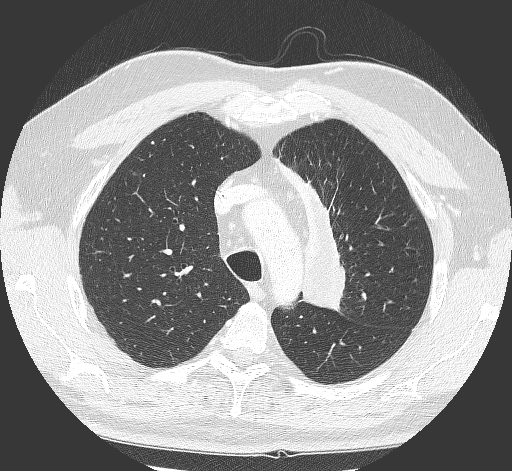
CT of the chest with intravenous contrast, axial image, lung window settings.
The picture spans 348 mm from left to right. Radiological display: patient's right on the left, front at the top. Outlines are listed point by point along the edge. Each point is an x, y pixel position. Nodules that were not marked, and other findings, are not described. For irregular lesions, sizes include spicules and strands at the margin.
Description: Solid mass in the left upper lung, abutting the mediastinal or hilar structures, about 110 x 37 mm. It is dense throughout, with no ground-glass part. Its edge follows 278,160 283,176 302,198 310,227 306,248 304,300 338,310 345,285 345,274 338,257 328,214 316,191 300,174 288,171.
Conclusion: Left upper zone: solid mass, 110 mm.